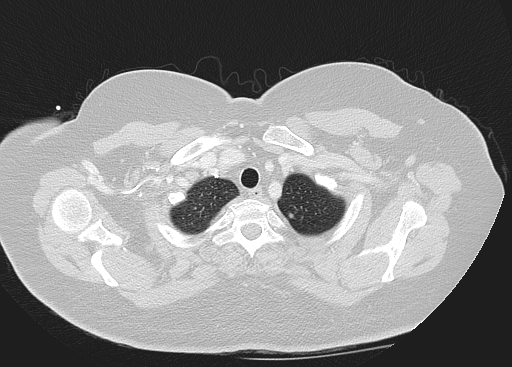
CT of the lungs with intravenous contrast, transverse slice, lung window (level -450, width 1500 HU).
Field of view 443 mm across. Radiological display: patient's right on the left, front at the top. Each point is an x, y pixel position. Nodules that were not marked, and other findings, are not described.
{"findings": "There is a lung nodule in the apical zone of the left lung, measuring about 5 mm.", "position": "It lies at (292, 216)."}